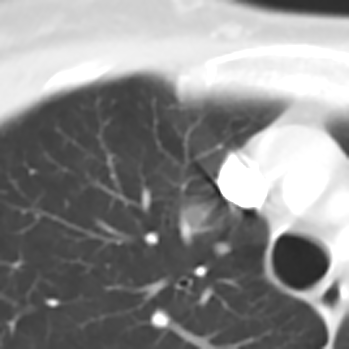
CT of the lungs, series of three enlarged axial images, cranial to caudal, lung window.
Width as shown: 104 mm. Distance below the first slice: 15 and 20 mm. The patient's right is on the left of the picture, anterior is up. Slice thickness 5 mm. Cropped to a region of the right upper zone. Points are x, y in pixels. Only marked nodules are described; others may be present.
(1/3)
This slice shows a solid nodule of about 1.0 x 0.8 cm in the upper zone of the right lung. Position: (196, 217).
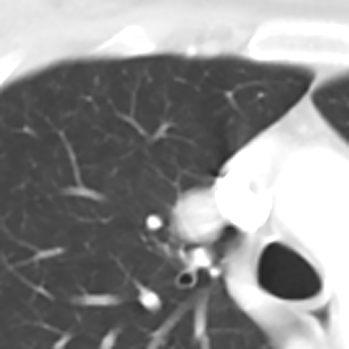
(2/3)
A rounded solid nodule is seen in the upper zone of the right lung, against the mediastinum or hilum; it measures about 1.7 x 1.5 cm on this slice. It is of uniform soft-tissue density and hides the vessels within it.
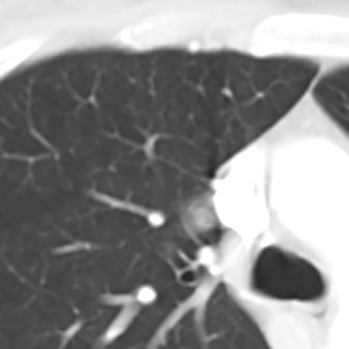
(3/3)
A solid nodule is seen in the upper zone of the right lung; it measures about 1.1 x 0.9 cm on this slice.
Conclusion: Solid nodule in the right upper lung, up to 1.7 cm on these images.